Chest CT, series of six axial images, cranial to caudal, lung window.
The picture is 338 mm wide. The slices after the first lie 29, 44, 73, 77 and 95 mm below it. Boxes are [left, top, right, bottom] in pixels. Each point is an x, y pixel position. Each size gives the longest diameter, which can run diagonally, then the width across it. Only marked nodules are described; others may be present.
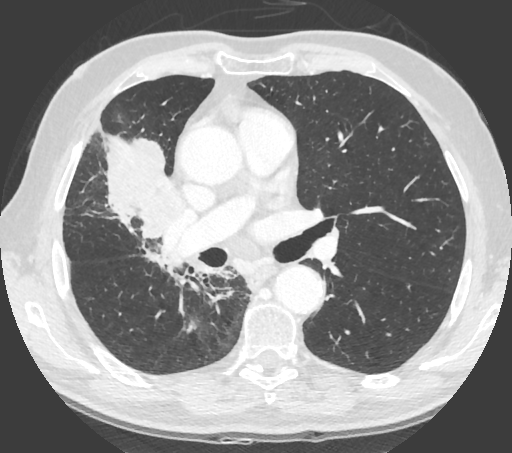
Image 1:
There is a solid mass in the mid zone of the right lung, measuring about 79 x 46 mm. Position: [104, 132, 184, 238].
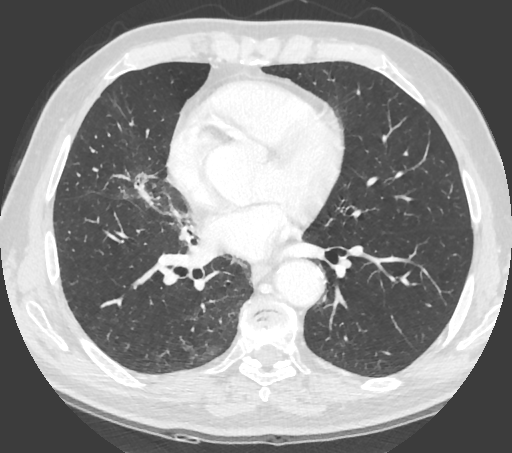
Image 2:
No nodule is recorded at this level.
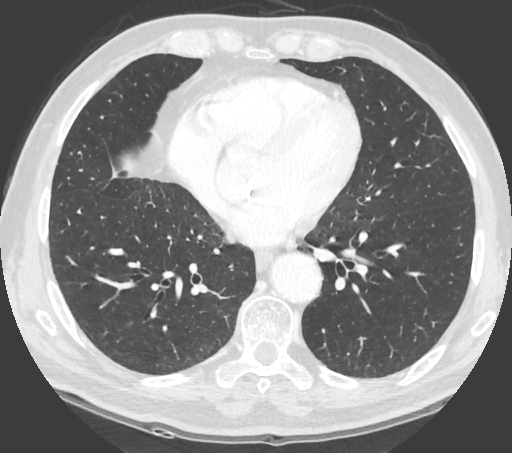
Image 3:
No marked nodule on this slice.
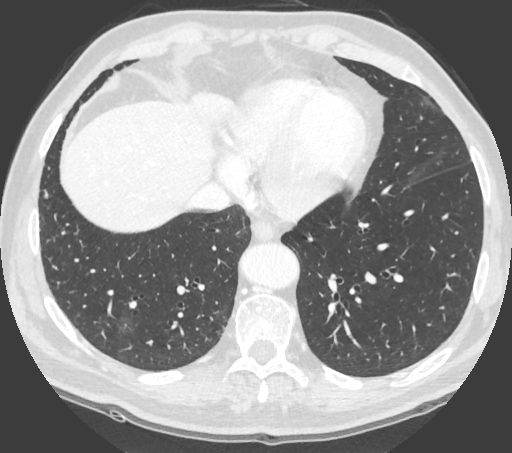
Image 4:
This slice shows a nodule of about 5 x 3 mm in the lower zone of the right lung. Position: (47, 193).
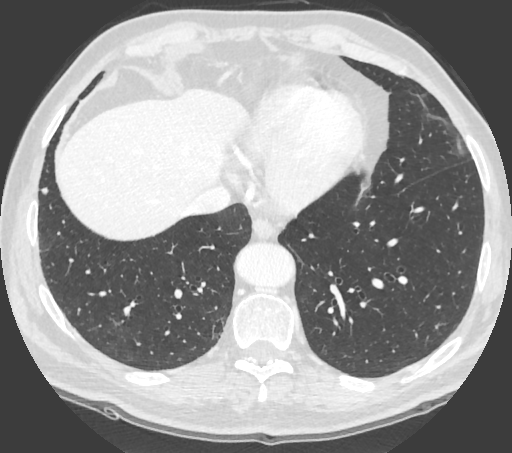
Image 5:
This slice shows a nodule of about 4 mm in the right lower zone. It lies at (45, 191).
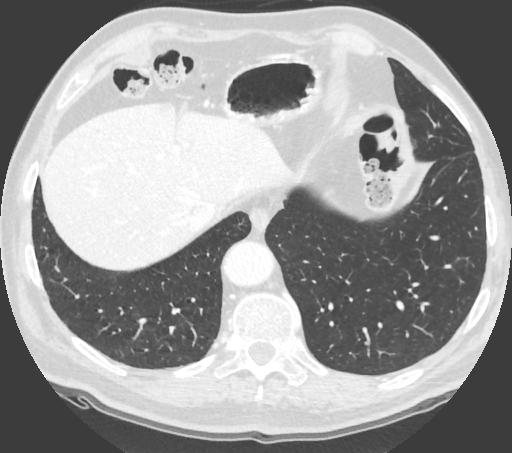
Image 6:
No marked nodule on this slice.
Impression: Multiple pulmonary lesions in the right lung.